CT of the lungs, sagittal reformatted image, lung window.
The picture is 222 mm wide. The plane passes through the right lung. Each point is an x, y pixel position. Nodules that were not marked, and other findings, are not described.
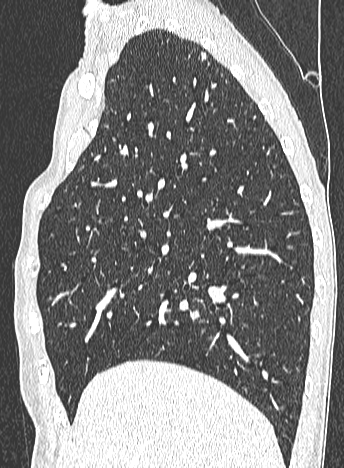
Description: A pulmonary nodule is seen in the right upper lobe, posterior; it measures about 0.7 x 0.4 cm on this plane. It lies at (204, 56).
Summary: Right upper lobe: pulmonary nodule, mean diameter 0.5 cm.